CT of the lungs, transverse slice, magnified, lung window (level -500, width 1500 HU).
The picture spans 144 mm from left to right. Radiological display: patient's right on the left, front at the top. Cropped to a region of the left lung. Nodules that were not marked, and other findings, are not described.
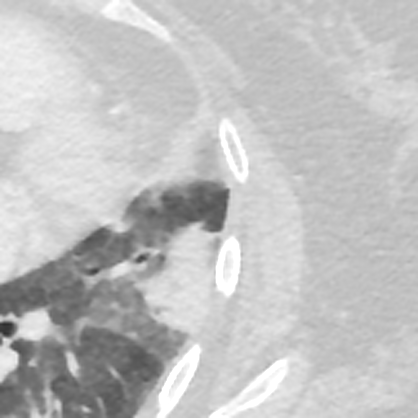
Description: There is a solid lung mass in the left lung, measuring about 3.8 x 2.6 cm in its largest part. It is cut in two separate parts on this slice.